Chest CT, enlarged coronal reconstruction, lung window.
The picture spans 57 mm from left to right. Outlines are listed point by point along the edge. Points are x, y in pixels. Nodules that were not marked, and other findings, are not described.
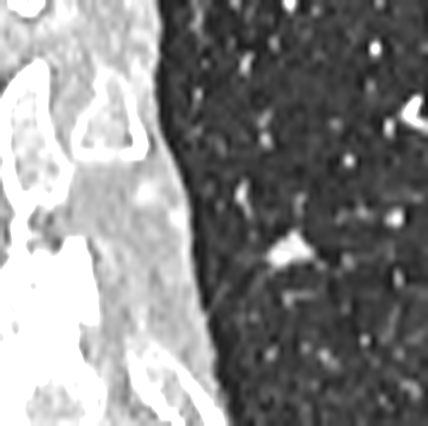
- Findings: There is a solid nodule in the lung, measuring about 6 mm.
- Position: Its edge follows 316,249 292,232 271,242 270,263 288,268 314,259.